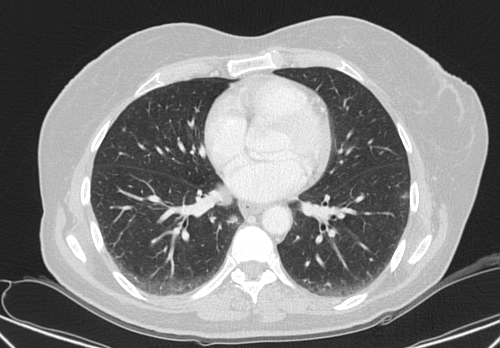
Thoracic CT with intravenous contrast, whole-chest slice followed by magnified views.
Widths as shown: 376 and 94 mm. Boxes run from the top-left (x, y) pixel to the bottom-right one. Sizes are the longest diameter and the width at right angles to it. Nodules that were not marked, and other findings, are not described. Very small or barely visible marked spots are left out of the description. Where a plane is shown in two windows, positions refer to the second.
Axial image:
Irregular solid lesion in the right lung, about 16 x 11 mm. It lies within (216, 185) to (231, 203).
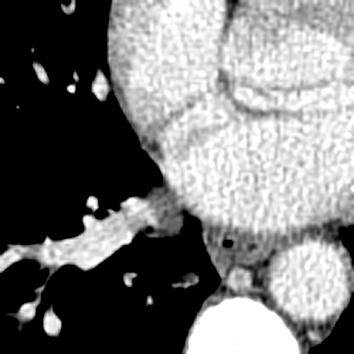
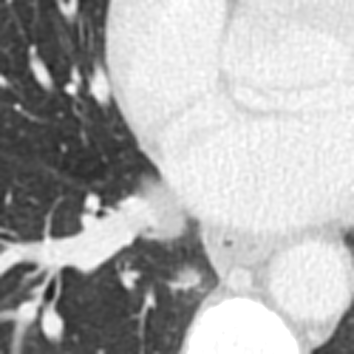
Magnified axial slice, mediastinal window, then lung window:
A solid lesion is seen in the lung; it measures about 16 x 11 mm on this slice. It is of uniform soft-tissue density and hides the vessels within it. Location on the image: (139, 181) to (183, 234).
Conclusion: Solid lesion in the right lung, up to 16 mm on these images.